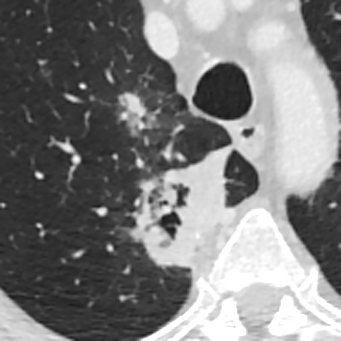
Chest CT, axial slice, magnified, lung window settings.
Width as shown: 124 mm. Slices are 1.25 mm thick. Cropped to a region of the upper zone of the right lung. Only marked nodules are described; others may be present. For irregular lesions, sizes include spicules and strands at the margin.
FINDINGS: There is a group of merging nodules or irregular mass in the upper zone of the right lung, against the mediastinum or hilum, measuring about 51 x 30 mm.